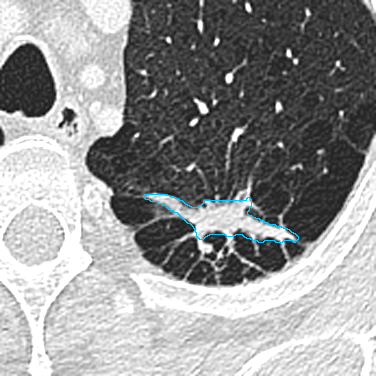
CT of the lungs, transverse slice, magnified, lung window.
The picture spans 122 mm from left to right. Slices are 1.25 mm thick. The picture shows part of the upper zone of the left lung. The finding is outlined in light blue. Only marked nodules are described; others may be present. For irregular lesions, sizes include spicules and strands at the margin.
There is an elongated, band-like lesion in the upper zone of the left lung, peripheral, measuring about 51 by 16 mm. It is of uniform soft-tissue density and hides the vessels within it.